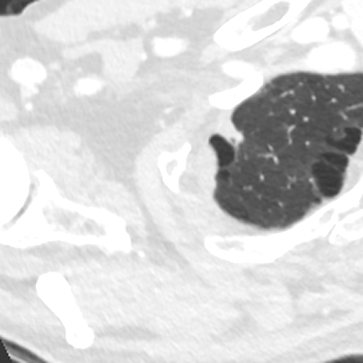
Thoracic CT, series of seven magnified axial images, cranial to caudal, lung window settings.
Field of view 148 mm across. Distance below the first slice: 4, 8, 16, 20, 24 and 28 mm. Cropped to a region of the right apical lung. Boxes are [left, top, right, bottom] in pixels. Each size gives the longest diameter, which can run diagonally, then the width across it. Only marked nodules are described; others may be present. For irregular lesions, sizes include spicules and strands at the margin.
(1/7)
Solid lung mass in the right apical lung, about 2.5 x 1.0 cm in its largest part. On this slice it appears as two separate parts. Location on the image: [193, 137, 216, 197].
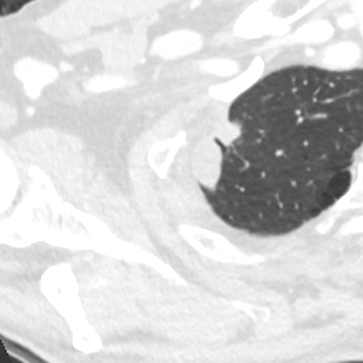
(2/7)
There is a solid lung mass in the right apical lung, measuring about 3.2 x 1.7 cm. Position: [192, 110, 239, 187].
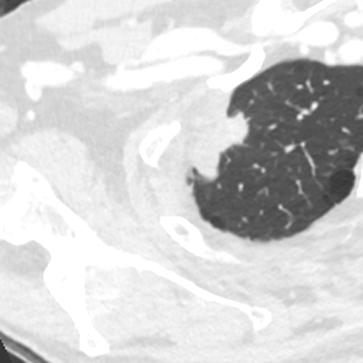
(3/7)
Irregular solid lung mass in the right apical lung, abutting the pleura, about 3.0 x 2.0 cm. Location on the image: [190, 105, 248, 177].
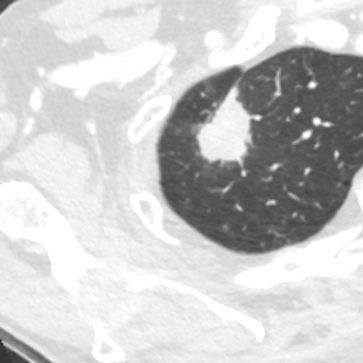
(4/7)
There is a solid lung mass in the right apical lung, against the costal pleura, measuring about 3.0 x 2.0 cm. It is of uniform soft-tissue density and hides the vessels within it. Location on the image: [198, 89, 249, 160].
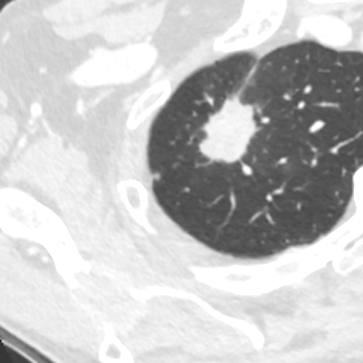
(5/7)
This slice shows a solid lung mass of about 2.7 x 2.0 cm in the right apical zone, abutting the pleura. It lies within [200, 98, 254, 160].
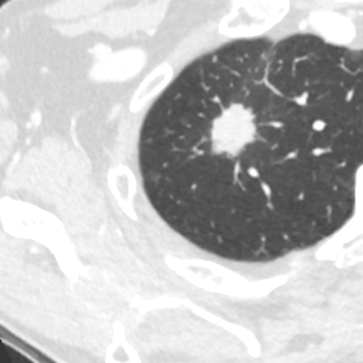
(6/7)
Solid lung mass in the apical zone of the right lung, about 2.0 x 1.7 cm. Location on the image: [213, 106, 253, 152].
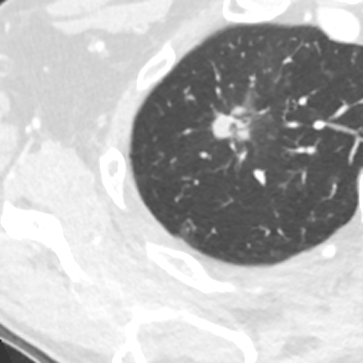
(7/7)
This slice shows a solid lung mass of about 1.6 x 1.0 cm in the right apical zone. It is larger on the slices above. It lies within [213, 114, 251, 142].
Summary: Solid lung mass in the apical zone of the right lung, up to 3.2 cm on these images.